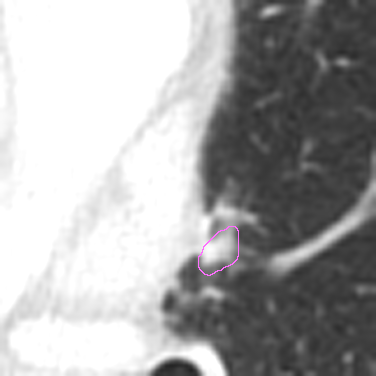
Chest CT, transverse slice, magnified, lung window (level -550, width 1400 HU).
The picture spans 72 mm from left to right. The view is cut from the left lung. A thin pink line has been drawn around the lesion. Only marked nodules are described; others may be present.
FINDINGS: A solid lesion is seen in the left lung; it measures about 1.0 x 0.6 cm on this slice.